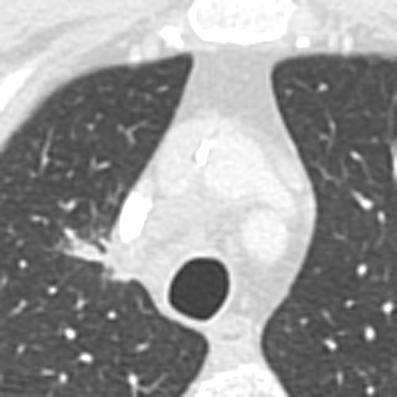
CT of the chest, series of six magnified axial images, cranial to caudal, lung window settings.
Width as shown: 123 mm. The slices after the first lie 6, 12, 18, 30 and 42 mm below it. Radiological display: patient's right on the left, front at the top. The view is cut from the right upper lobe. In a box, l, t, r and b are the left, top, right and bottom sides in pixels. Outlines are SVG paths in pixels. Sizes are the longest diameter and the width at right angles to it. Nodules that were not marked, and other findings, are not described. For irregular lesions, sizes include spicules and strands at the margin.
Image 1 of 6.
This slice shows two pulmonary nodules. (1) Solid lesion, 18 by 8 mm, in the right upper lobe, outline M185 243L159 255L149 265L146 280L153 293L160 290L171 266L188 249Z. (2) 21 by 13 mm solid lesion in the right upper lobe, within l=149, t=199, r=210, b=241.
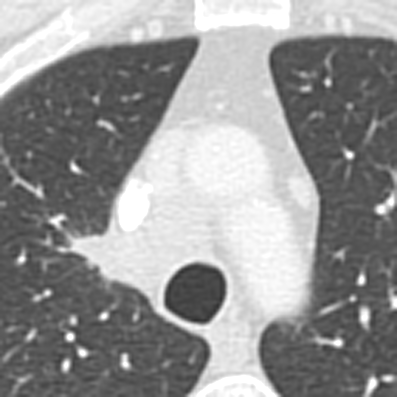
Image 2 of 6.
There is a solid lesion in the right upper lobe, abutting the mediastinal or hilar structures, measuring about 46 by 31 mm. It lies within l=74, t=189, r=219, b=299.
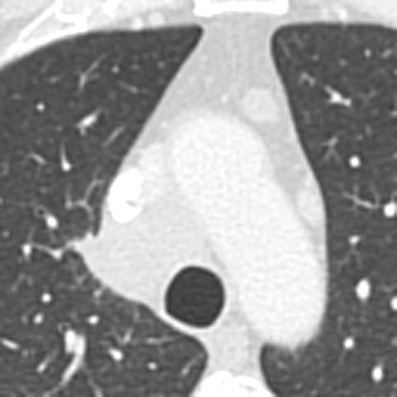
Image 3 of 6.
This slice shows a solid lesion of about 42 by 37 mm in the right upper lobe, against the mediastinum or hilum. It is of uniform soft-tissue density and hides the vessels within it. Position: l=78, t=187, r=213, b=305.
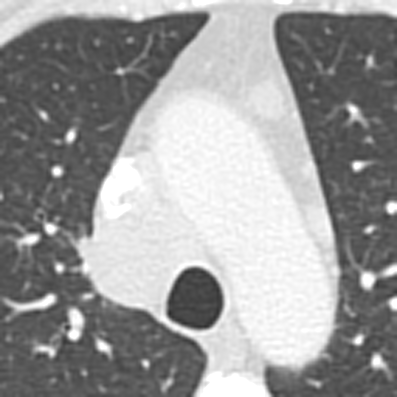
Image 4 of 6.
This slice shows a solid lesion of about 48 by 40 mm in the right upper lobe, abutting the mediastinal or hilar structures. Its bounding box is l=81, t=155, r=210, b=309.
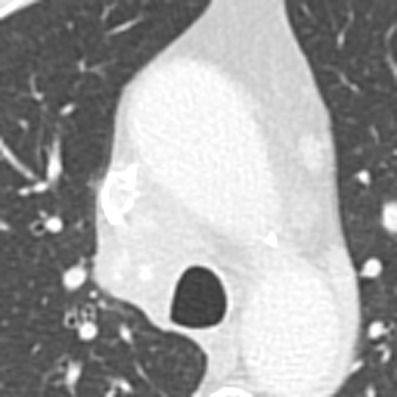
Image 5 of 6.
Solid lesion in the right upper lobe, abutting the mediastinal or hilar structures, about 44 by 36 mm. It lies within l=96, t=186, r=210, b=327.
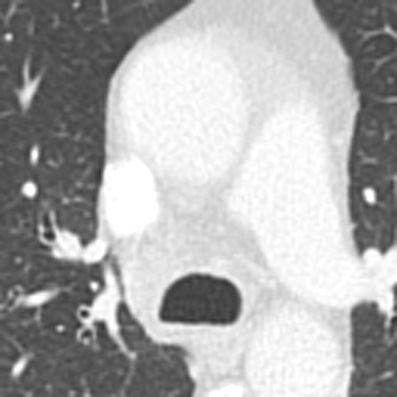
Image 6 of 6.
Solid lesion in the right upper lobe, about 29 by 18 mm. Position: l=127, t=239, r=194, b=327.
Conclusion: Multiple pulmonary lesions in the right lung.